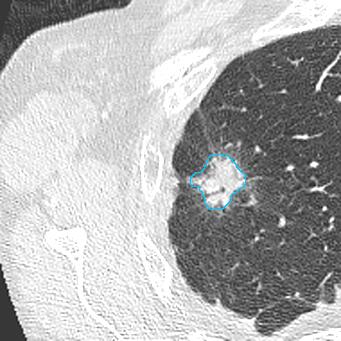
CT of the chest, magnified transverse slice, lung window settings.
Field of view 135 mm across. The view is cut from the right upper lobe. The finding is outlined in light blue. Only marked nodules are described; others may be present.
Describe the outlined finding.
This slice shows a lung nodule of about 21 by 20 mm in the right upper lobe, peripheral.